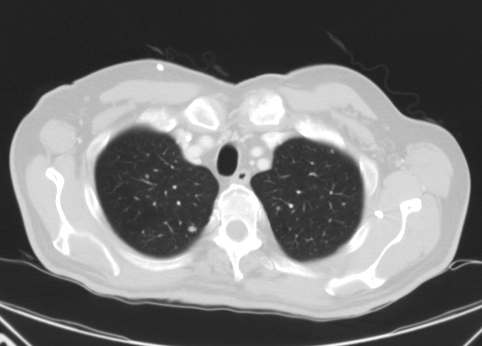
CT of the chest with intravenous contrast, axial image, lung window settings.
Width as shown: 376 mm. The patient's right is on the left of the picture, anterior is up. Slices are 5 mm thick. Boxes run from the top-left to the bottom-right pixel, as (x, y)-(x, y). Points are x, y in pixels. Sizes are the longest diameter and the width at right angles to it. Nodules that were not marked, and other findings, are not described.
- Findings: Four nodules are seen on this slice. (1) 4 mm nodule in the right upper zone, surrounded by aerated lung, at (147, 176). (2) Nodule, 7 x 5 mm, in the right upper lung, posterior, within (188, 227)-(197, 232). (3) 5 mm nodule in the left upper lung, at (278, 208). (4) 4 mm nodule in the left upper zone, anterior, peripheral, at (332, 151).
- Impression: Multiple pulmonary nodules in both lungs, up to 7 mm here.